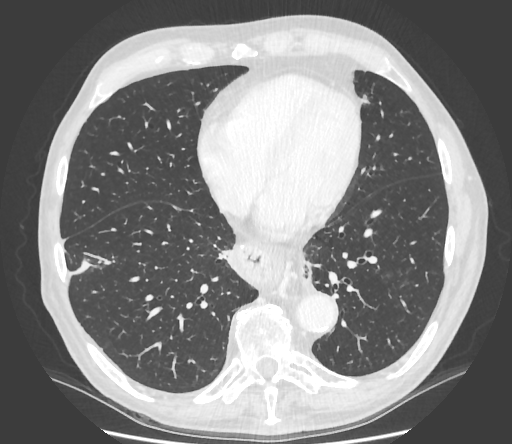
CT of the chest, series of five axial images, cranial to caudal, lung window settings.
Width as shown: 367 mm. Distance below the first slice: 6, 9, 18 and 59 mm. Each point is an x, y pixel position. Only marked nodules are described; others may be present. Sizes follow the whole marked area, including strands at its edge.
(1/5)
Irregular nodule or cluster of touching nodules in the lower zone of the right lung, about 12 by 8 mm. It is larger on the slices below. Position: (227, 254).
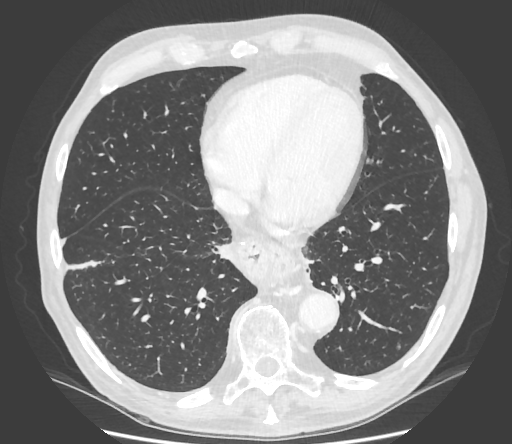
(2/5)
Cluster of touching nodules or irregular nodule in the right lower lung, about 16 by 11 mm. It is larger on the slices below. It lies at (226, 252).
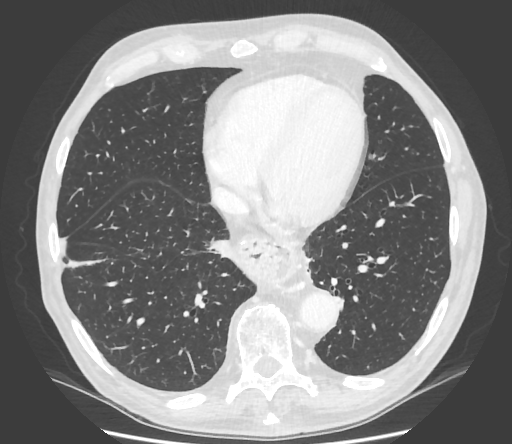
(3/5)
This slice shows an irregular nodule or cluster of touching nodules of about 26 by 17 mm in the right lower lung. Position: (225, 248).
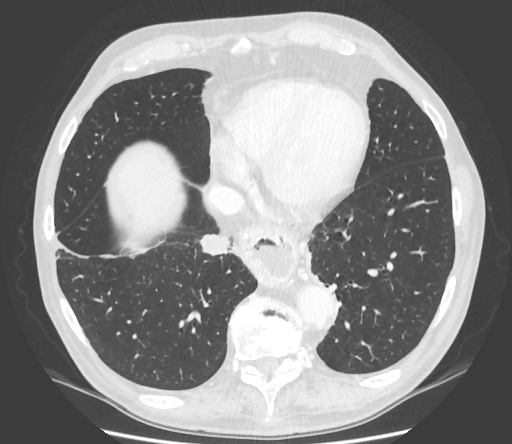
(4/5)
A solid nodule is seen in the right lower zone; it measures about 22 by 17 mm on this slice. It lies at (213, 244).
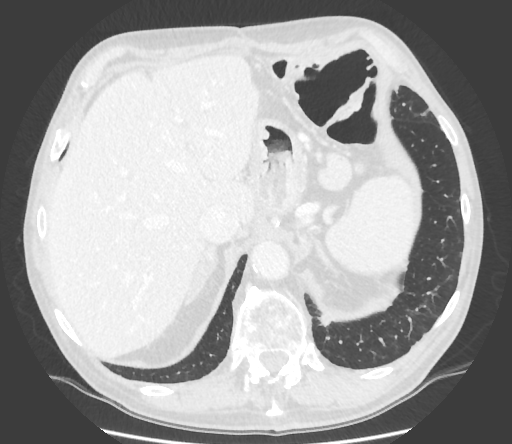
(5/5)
A solid nodule is seen in the left basal lung, posterior; it measures about 6 mm on this slice. It is larger on the slices above. Position: (325, 322).
IMPRESSION: These slices show multiple nodules in both lungs.